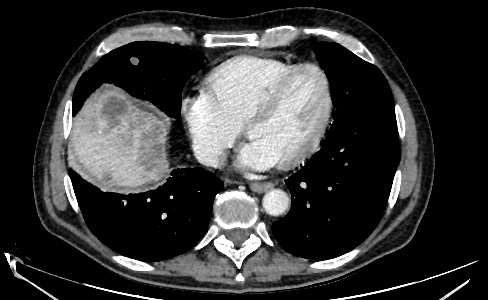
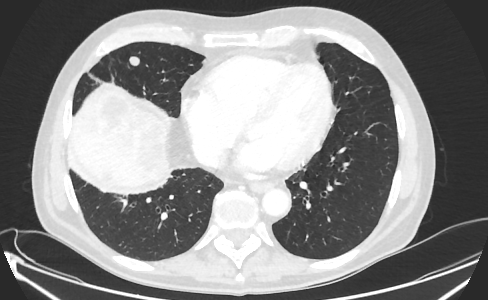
Chest CT with intravenous contrast, axial image at the level of the lower lung zones, mediastinal window, then lung window.
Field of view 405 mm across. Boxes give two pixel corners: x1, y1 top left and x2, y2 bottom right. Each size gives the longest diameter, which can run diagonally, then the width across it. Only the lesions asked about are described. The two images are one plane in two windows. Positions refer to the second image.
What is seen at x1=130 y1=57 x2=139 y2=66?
Solid lung nodule in the right lower zone, anterior, about 9 mm.